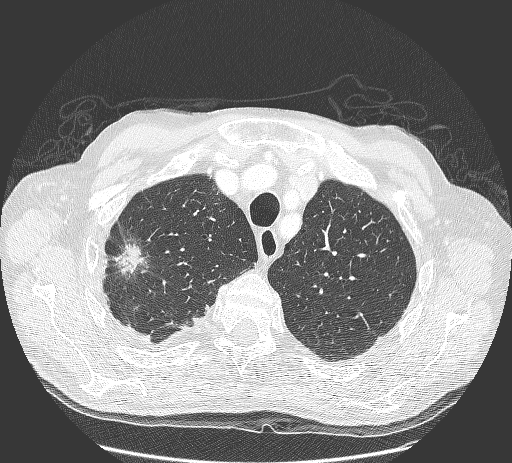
Thoracic CT with intravenous contrast, axial slice through the upper lungs, lung window (level -600, width 1500 HU).
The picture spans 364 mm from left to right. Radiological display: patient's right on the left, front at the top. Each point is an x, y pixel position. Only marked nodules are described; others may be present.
There is a nodule in the upper zone of the right lung, peripheral, measuring about 25 by 18 mm. Distance to the pleura is about 6 mm. Position: (131, 258).